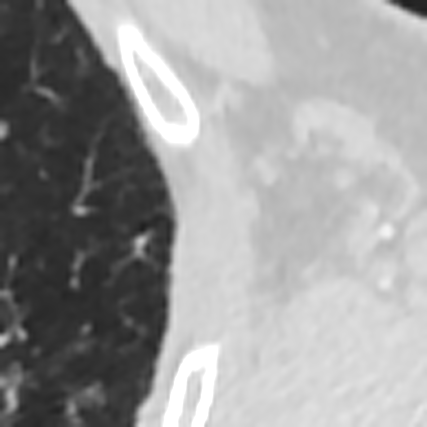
Chest CT, enlarged axial image, lung window (level -450, width 1500 HU).
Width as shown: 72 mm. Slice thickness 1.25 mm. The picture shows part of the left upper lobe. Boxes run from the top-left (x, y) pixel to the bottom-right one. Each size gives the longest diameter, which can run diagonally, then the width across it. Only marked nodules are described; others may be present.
FINDINGS: There is a pulmonary nodule in the left upper lobe, measuring about 3 mm. It is larger on the slices below. It lies within (136, 238) to (148, 254).